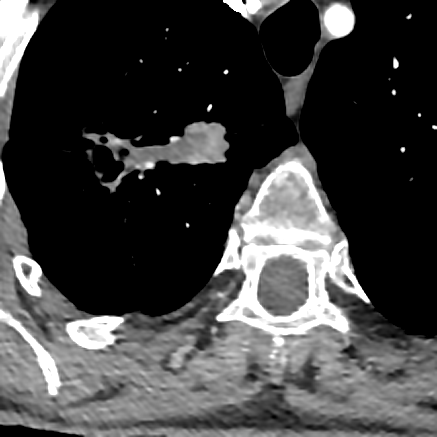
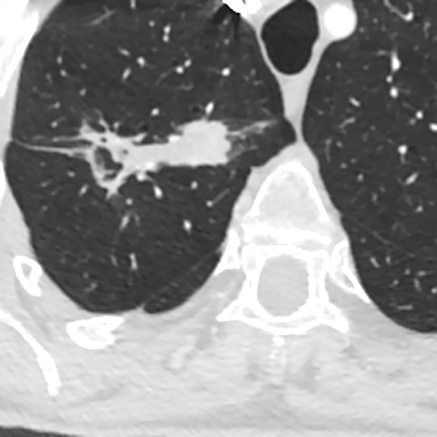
CT of the lungs, enlarged axial slice, mediastinal window, then lung window.
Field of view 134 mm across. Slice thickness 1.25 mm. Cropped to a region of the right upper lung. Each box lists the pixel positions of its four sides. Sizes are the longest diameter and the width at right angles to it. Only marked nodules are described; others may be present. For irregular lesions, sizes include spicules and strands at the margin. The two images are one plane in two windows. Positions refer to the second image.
- Findings: There is a solid mass in the right upper zone, away from the chest wall, measuring about 4.5 x 2.4 cm.
- Appearance: It is of soft-tissue attenuation, about 40 HU.
- Position: left=82, top=121, right=229, bottom=192.
- Impression: Right upper zone: solid mass, 4.5 cm.